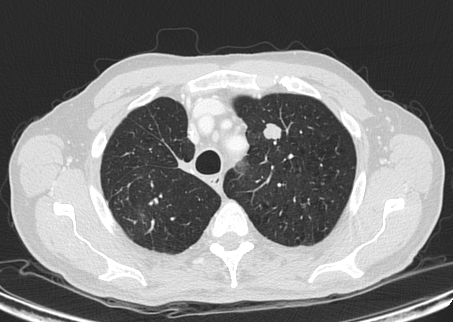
Thoracic CT with intravenous contrast, an overview slice, then enlarged views.
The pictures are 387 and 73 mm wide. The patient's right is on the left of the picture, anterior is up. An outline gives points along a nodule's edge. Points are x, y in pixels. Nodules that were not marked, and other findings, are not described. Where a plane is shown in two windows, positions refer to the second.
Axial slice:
Solid nodule in the left upper lobe, anteriorly, away from the chest wall, about 17 x 15 mm. Its outline runs through 267,124 266,126 267,127 263,132 264,136 267,139 280,138 282,131 275,124 270,123.
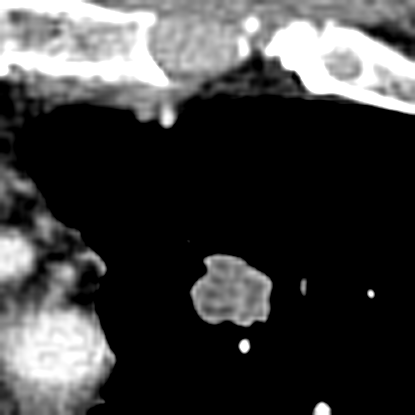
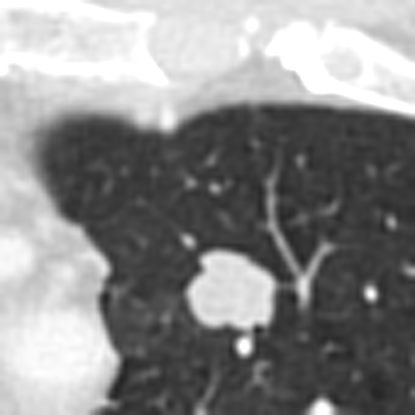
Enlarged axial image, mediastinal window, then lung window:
This slice shows a solid nodule of about 17 x 15 mm in the left upper lobe, away from the chest wall. It is dense throughout, with no ground-glass part. On the soft-tissue window it remains visible, about 20 HU. Its outline runs through 208,254 203,272 186,295 191,315 208,331 255,331 271,325 280,288 245,254.
IMPRESSION: Solid nodule in the left upper lobe, up to 17 mm on these images.